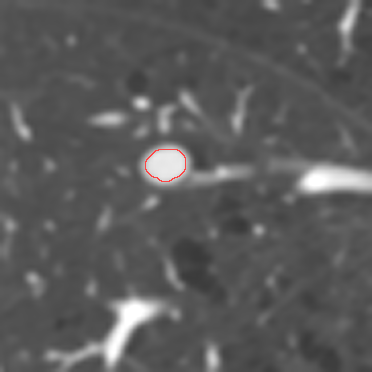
CT of the lungs, enlarged transverse slice, lung window (level -600, width 1500 HU).
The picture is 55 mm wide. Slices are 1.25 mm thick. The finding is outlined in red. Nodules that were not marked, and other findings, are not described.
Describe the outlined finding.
This slice shows a solid nodule of about 6 x 4 mm in the lung.